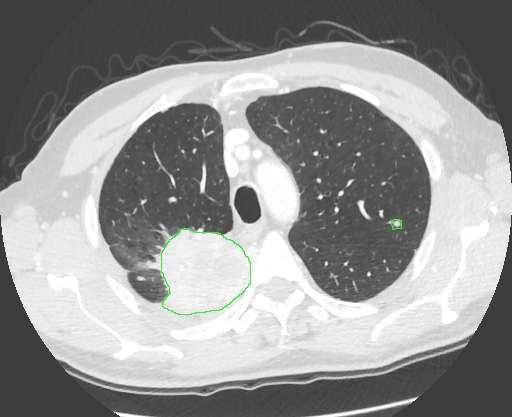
CT of the lungs with intravenous contrast, axial slice, lung window.
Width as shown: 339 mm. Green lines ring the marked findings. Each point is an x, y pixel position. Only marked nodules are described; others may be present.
Findings: There are two pulmonary lesions on this slice. (1) 64 by 58 mm solid mass in the upper zone of the right lung, posteriorly, at (205, 272). (2) Pulmonary nodule, 6 mm, in the left upper zone, surrounded by aerated lung, at (396, 223).
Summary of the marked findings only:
Two pulmonary lesions, one in each lung, the largest 64 mm on this slice.